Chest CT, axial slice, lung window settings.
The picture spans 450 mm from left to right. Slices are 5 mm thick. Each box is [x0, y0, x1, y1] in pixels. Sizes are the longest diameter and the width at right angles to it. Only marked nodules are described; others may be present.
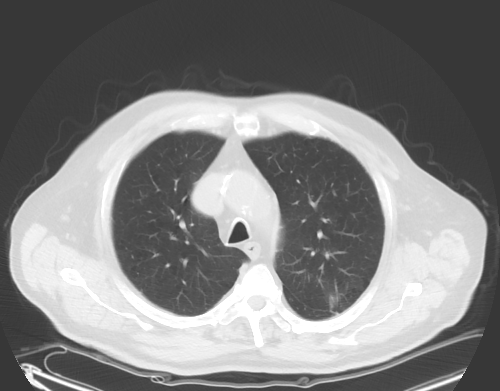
Findings: A mass is seen in the left upper zone, posteriorly; it measures about 18 by 12 mm on this slice. Position: [329, 295, 343, 310].